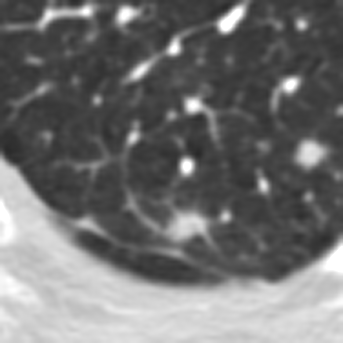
Chest CT, enlarged transverse slice, lung window (level -500, width 1500 HU).
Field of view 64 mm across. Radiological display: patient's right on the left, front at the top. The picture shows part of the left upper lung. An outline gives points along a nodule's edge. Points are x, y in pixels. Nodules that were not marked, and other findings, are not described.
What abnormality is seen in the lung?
This slice shows a solid nodule of about 6 x 4 mm in the left upper zone.
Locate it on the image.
Its edge follows 199,224 184,219 172,235 182,240 198,232.